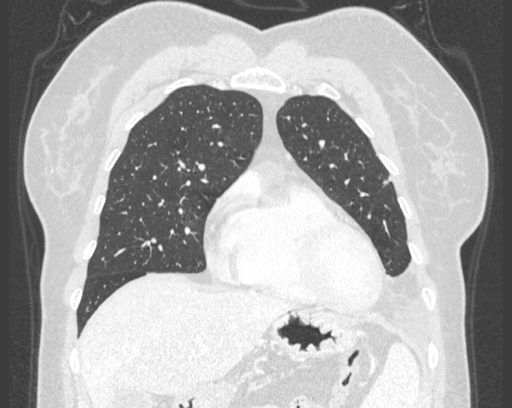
Thoracic CT, coronal reconstruction, lung window (level -600, width 1600 HU).
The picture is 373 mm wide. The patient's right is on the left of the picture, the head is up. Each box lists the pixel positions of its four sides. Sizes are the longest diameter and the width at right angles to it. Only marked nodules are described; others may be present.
A solid nodule is seen in the left mid lung; it measures about 5 mm on this plane. Location on the image: left=383, top=180, right=389, bottom=184.